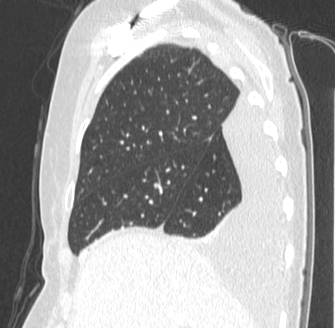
CT of the chest with intravenous contrast, sagittal reconstruction, lung window (level -600, width 1500 HU).
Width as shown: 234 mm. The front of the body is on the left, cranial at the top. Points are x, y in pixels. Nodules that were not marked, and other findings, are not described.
This plane shows a nodule of about 0.5 x 0.4 cm in the lung. It lies at (156, 183).